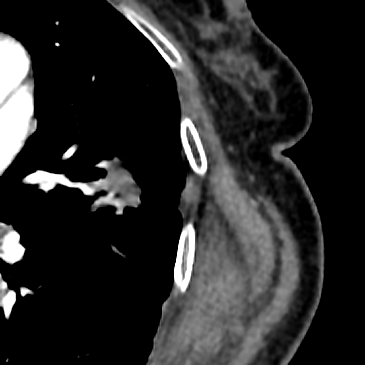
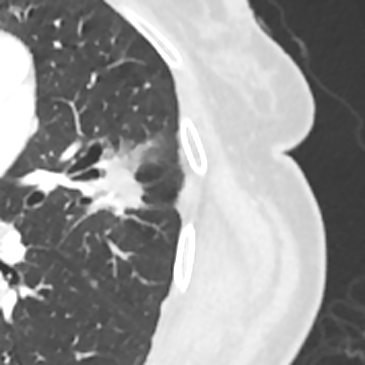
CT of the lungs, axial slice, magnified, mediastinal window, then lung window.
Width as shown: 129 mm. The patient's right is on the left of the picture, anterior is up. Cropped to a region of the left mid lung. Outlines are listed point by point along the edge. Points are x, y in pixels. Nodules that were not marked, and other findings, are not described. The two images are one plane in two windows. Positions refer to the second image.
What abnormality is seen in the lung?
Irregularly shaped solid lung nodule in the left mid zone, about 24 x 20 mm.
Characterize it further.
On the soft-tissue window it remains visible, about 30 HU.
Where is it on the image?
Outline: 139,147 132,155 112,161 93,186 93,192 98,197 107,199 120,211 133,211 145,205 145,196 135,180 141,160.